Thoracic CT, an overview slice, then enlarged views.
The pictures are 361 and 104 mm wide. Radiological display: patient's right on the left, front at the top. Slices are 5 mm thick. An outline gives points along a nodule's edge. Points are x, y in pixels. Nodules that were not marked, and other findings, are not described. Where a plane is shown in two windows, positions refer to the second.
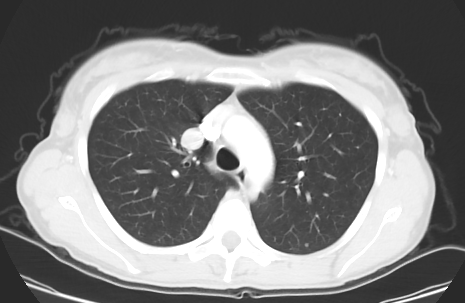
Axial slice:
A solid pulmonary nodule is seen in the right upper lobe, abutting the mediastinal or hilar structures; it measures about 2.0 x 1.7 cm on this slice. Outline: 197,127 192,127 187,130 182,138 183,147 189,150 195,150 201,146 203,141 203,135 201,130.
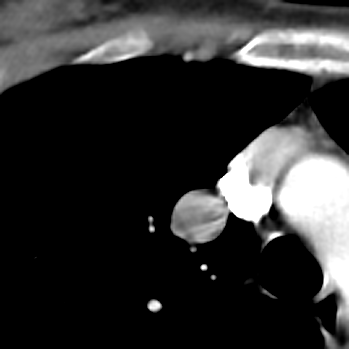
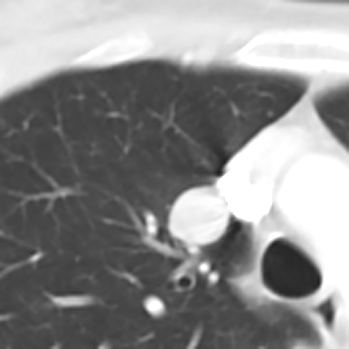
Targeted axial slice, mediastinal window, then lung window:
This slice shows a solid pulmonary nodule of about 2.0 x 1.7 cm in the right upper lobe, abutting the mediastinal or hilar structures. It is of uniform soft-tissue density and hides the vessels within it. Its outline runs through 212,185 199,185 186,193 177,204 172,215 172,235 191,246 207,246 223,235 228,222 228,207 223,194.
Conclusion: Solid pulmonary nodule in the right upper lobe, up to 2.0 cm on these images.